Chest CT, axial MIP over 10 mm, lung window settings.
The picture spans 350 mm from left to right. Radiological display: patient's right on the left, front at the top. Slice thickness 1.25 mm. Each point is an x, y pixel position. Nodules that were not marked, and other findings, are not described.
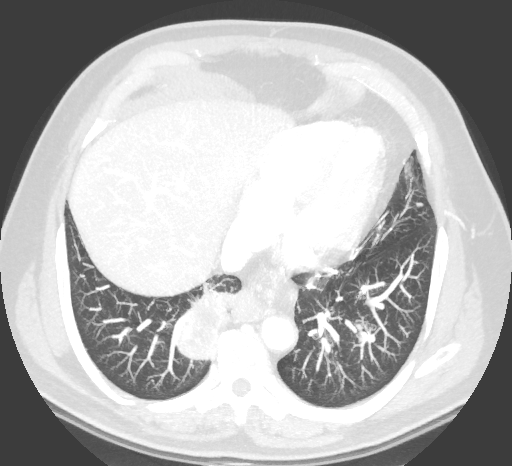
Findings: Solid lung mass in the right lower lobe, about 54 by 38 mm. Position: (200, 329).
Impression: 54 mm solid lung mass in the right lower lobe.